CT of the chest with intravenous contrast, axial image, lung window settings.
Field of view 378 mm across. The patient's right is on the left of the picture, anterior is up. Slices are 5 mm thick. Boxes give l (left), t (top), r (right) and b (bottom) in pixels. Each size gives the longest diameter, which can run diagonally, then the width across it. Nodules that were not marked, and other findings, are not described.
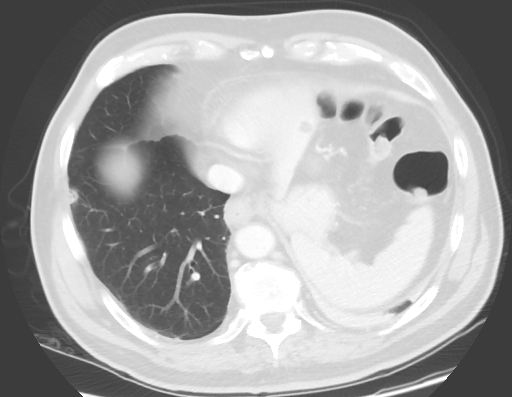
Findings: Lesion in the right lower lung, about 1.2 x 0.7 cm. It lies within l=70, t=187, r=78, b=203.